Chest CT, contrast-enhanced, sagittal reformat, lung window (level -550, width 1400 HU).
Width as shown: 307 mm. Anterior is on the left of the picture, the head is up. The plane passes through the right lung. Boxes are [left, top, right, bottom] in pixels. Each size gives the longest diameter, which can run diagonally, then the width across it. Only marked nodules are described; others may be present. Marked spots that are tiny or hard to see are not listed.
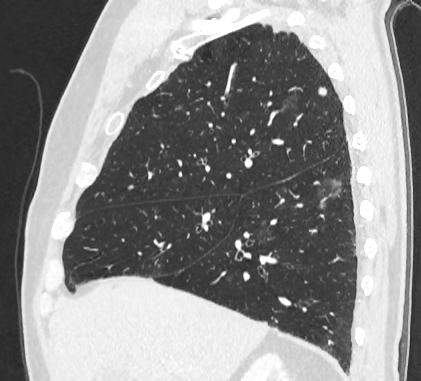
Description: This plane shows a rounded solid nodule of about 7 mm in the upper zone of the right lung, posterior. It is of uniform soft-tissue density and hides the vessels within it. Location on the image: [318, 88, 327, 95].
Impression: Upper zone of the right lung: solid nodule, 7 mm.